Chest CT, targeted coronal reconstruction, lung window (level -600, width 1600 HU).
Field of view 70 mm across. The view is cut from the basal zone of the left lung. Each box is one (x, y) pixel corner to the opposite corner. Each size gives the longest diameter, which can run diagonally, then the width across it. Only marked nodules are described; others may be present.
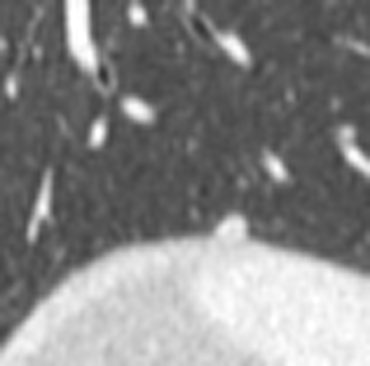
Findings: A lung nodule is seen in the left basal lung; it measures about 0.4 x 0.4 cm on this plane. Its bounding box is (225, 212) to (246, 232).